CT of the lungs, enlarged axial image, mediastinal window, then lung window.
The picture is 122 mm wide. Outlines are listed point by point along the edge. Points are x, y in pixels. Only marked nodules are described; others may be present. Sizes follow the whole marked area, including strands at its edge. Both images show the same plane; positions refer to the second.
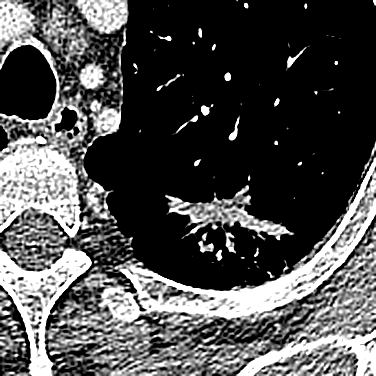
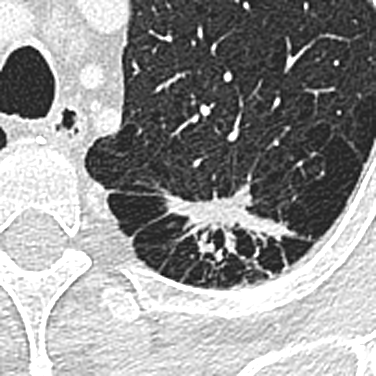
Description: There is an irregular solid mass in the lung, close to the pleura, measuring about 47 x 22 mm. It is dense throughout, with no ground-glass part. It is of soft-tissue attenuation, about 70 HU. It lies about 5 mm from the chest wall pleura. Its edge follows (299, 235) (287, 226) (247, 213) (253, 202) (246, 185) (222, 200) (183, 202) (161, 190) (170, 214) (186, 217) (192, 227) (222, 234) (233, 253) (238, 225) (253, 236) (285, 240).
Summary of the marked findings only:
47 mm solid mass in the lung.